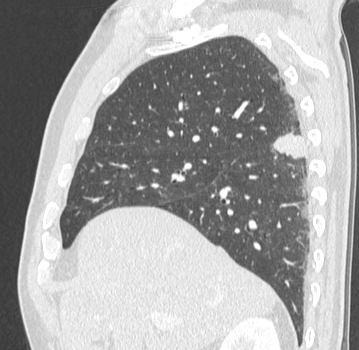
CT of the chest with intravenous contrast, sagittal reformatted image, lung window.
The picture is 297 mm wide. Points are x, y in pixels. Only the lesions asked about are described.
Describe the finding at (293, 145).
Solid nodule in the mid lung, posteriorly, about 28 by 20 mm. It is dense throughout, with no ground-glass part.